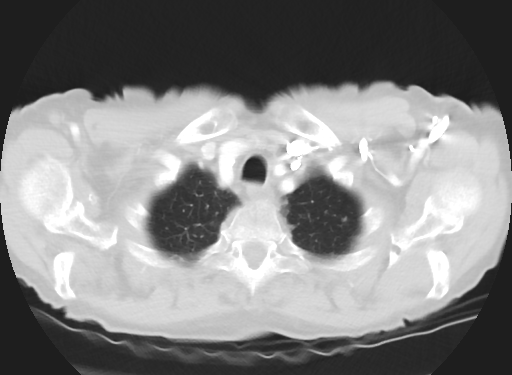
CT of the chest, transverse slice, lung window settings.
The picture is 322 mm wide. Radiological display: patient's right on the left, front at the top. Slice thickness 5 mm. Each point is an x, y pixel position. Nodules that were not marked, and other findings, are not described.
{"findings": "A pulmonary nodule is seen in the left upper lung, subpleural; it measures about 4 mm on this slice.", "appearance": "Distance to the pleura is about 8 mm.", "position": "(344, 219).", "impression": "Pulmonary nodule in the upper zone of the left lung, 4 mm in average diameter."}